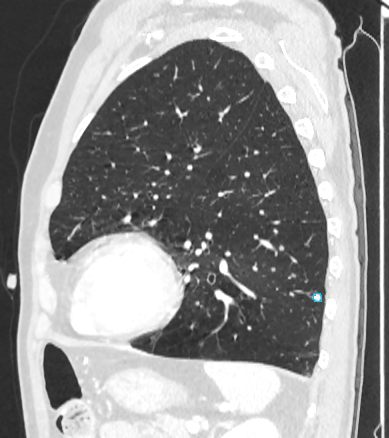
Thoracic CT with intravenous contrast, sagittal reformatted image, lung window settings.
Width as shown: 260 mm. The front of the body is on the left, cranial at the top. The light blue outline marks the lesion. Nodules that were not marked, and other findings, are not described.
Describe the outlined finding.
This plane shows a nodule of about 0.5 x 0.5 cm in the lower lobe, posteriorly.